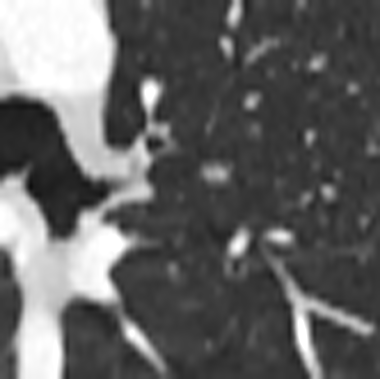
Chest CT, enlarged sagittal reformat, lung window (level -450, width 1500 HU).
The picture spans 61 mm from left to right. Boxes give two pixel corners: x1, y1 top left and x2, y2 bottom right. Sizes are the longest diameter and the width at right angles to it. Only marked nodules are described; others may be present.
FINDINGS: Nodule in the lung, about 3 mm. Location on the image: x1=210 y1=163 x2=229 y2=177.